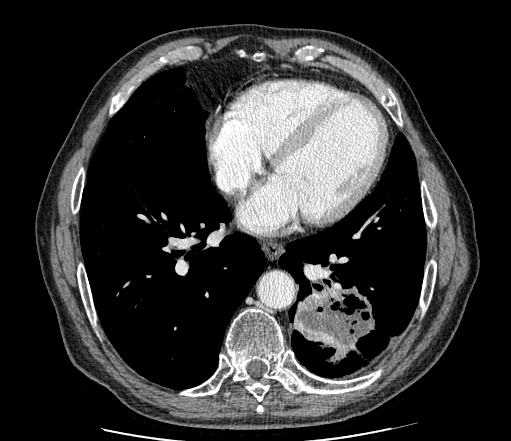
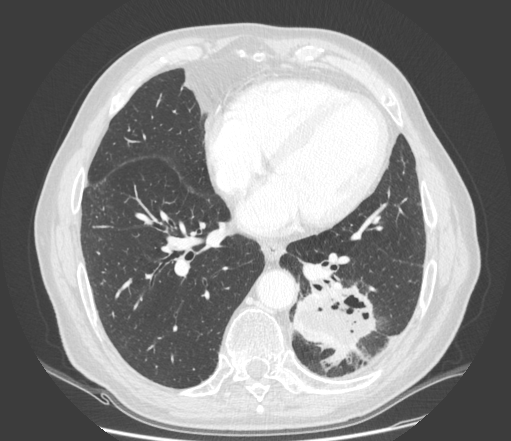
Chest CT, contrast-enhanced, axial slice, mediastinal window, then lung window.
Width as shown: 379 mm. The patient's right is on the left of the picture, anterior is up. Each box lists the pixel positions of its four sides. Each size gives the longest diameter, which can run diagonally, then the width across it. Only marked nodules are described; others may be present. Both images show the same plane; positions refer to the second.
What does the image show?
A cavitating mass is seen in the left lung, posteriorly; it measures about 6.8 x 6.1 cm on this slice.
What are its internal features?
There is cavitation within it.
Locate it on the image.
Location on the image: left=295, top=282, right=376, bottom=371.